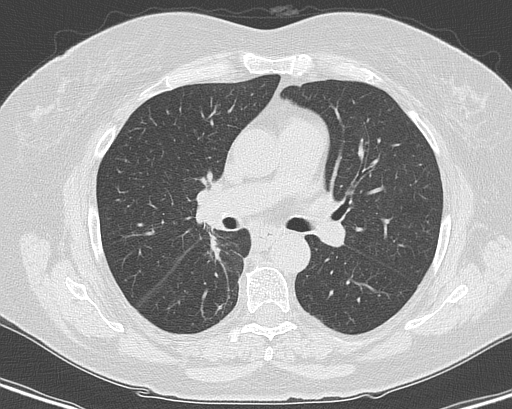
CT of the chest, four axial slices from top to bottom, lung window settings.
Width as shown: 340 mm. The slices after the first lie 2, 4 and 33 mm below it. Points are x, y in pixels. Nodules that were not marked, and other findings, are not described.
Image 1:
There is a solid nodule in the mid zone of the right lung, measuring about 18 by 6 mm. Location on the image: (216, 250).
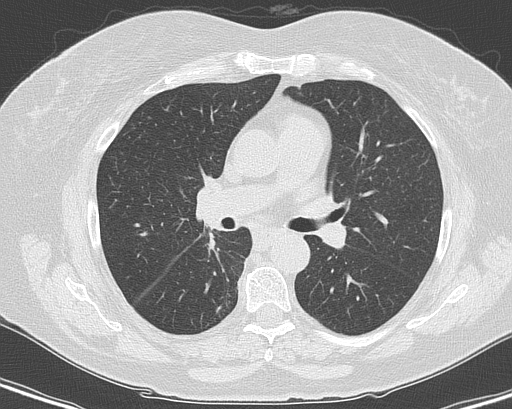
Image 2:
This slice shows a solid nodule of about 12 by 5 mm in the right mid zone. Location on the image: (212, 243).
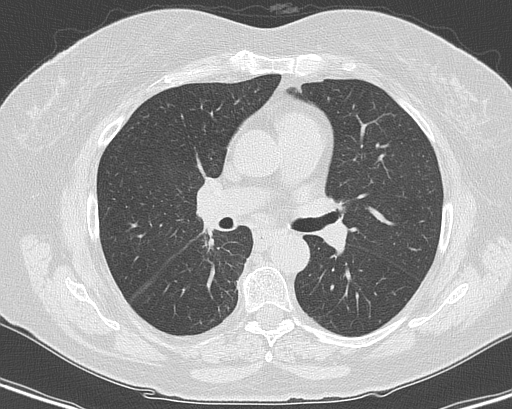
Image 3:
Solid nodule in the right mid lung, about 12 by 4 mm. It lies at (211, 242).
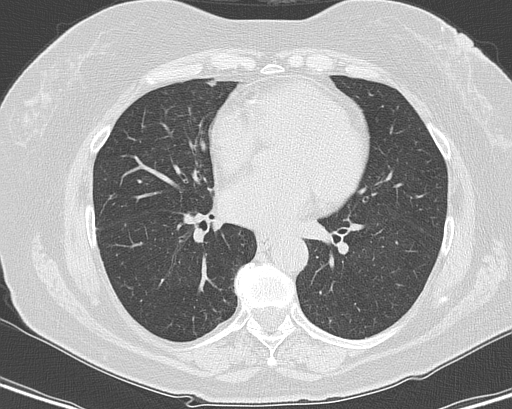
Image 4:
No nodule is recorded at this level.
Conclusion: Nodule in the right mid lung, up to 18 mm on these images.